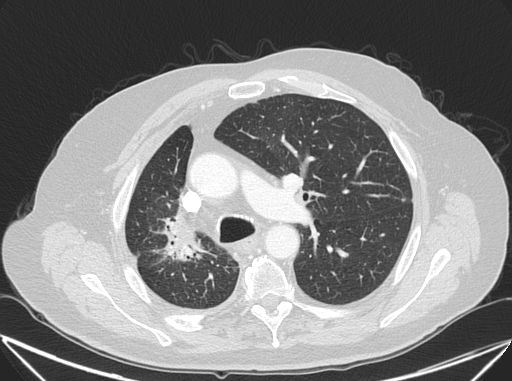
CT of the lungs, contrast-enhanced, axial image, lung window settings.
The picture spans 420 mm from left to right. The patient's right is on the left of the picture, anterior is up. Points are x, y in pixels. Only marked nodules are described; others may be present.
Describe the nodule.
Nodule in the left upper lobe, about 0.4 x 0.3 cm.
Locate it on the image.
It lies at (403, 200).